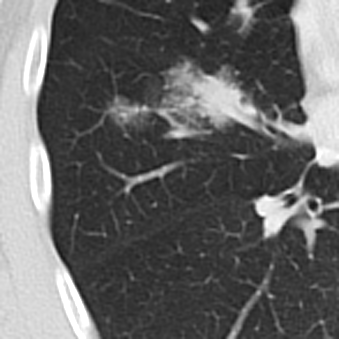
Chest CT, enlarged axial image, lung window settings.
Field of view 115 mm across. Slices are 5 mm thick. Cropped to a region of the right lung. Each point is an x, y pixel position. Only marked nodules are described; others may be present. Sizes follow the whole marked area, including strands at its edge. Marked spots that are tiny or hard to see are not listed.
This slice shows at least two lesions. (1) 14 x 11 mm lung nodule in the right lung, at (125, 110). (2) 35 x 22 mm irregular mass or group of merging nodules in the right lung, away from the chest wall, at (215, 97).